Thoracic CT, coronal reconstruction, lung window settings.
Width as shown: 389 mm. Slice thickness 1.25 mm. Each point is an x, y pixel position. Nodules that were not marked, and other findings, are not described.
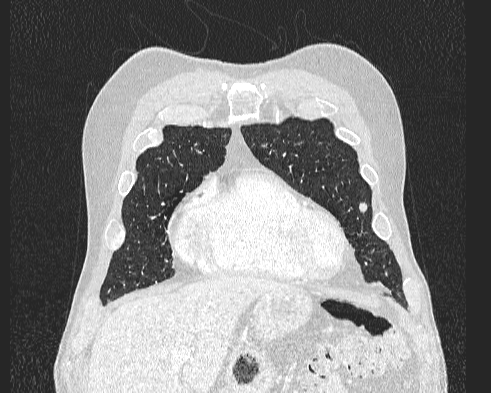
{"findings": "This plane shows a solid nodule of about 0.8 x 0.7 cm in the mid zone of the left lung.", "appearance": "It is dense throughout, with no ground-glass part.", "position": "It lies at (363, 206).", "impression": "Solid nodule in the left mid zone, mean diameter 0.7 cm."}